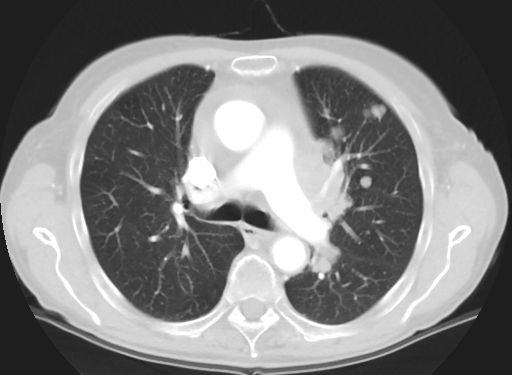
CT of the chest with intravenous contrast, axial slice, lung window.
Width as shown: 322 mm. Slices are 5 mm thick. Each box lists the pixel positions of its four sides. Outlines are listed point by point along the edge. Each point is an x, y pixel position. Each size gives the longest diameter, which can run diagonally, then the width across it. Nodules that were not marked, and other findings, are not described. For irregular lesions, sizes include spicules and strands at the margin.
Description: This slice shows at least five lesions. (1) 1.2 x 1.1 cm solid nodule in the left lung, posterior, outline (325, 258) (320, 257) (316, 259) (313, 265) (314, 272) (326, 272) (329, 270) (329, 264). (2) Nodule, 0.4 x 0.4 cm, in the left lung, anterior, at (326, 110). (3) 6.0 x 3.0 cm group of merging nodules or irregular mass in the left upper lobe, outline (339, 128) (318, 141) (322, 148) (308, 166) (314, 200) (333, 222) (353, 204) (342, 191) (340, 162) (329, 164) (334, 158) (331, 139) (344, 133). (4) 0.6 x 0.6 cm nodule in the left lung, away from the chest wall, within left=361, top=178, right=370, bottom=187. (5) Irregular nodule or cluster of touching nodules, 1.5 x 1.1 cm, in the left lung, anteriorly, outline (385, 106) (382, 103) (379, 103) (377, 105) (373, 105) (371, 110) (365, 109) (365, 118) (369, 118) (372, 114) (380, 119) (384, 115).
Conclusion: Multiple pulmonary lesions in the left lung, up to 6.0 cm here.